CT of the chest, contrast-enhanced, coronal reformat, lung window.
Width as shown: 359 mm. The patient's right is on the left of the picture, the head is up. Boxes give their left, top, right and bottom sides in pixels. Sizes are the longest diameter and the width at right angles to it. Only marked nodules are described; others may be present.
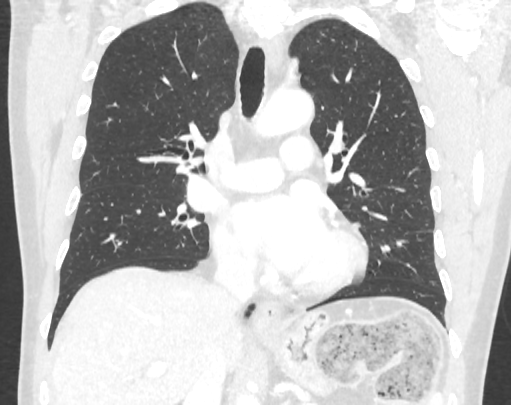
- Findings: This plane shows a pulmonary nodule of about 6 x 4 mm in the left lung.
- Position: left=353, top=222, right=361, bottom=226.